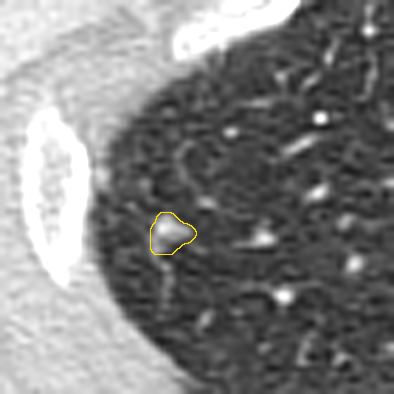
Thoracic CT, magnified transverse slice, lung window.
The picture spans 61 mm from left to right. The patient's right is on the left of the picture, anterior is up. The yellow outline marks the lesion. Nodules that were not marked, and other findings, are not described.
- Findings: Nodule in the lung, close to the pleura, about 7 mm.
- Impression: Nodule in the lung, 7 mm.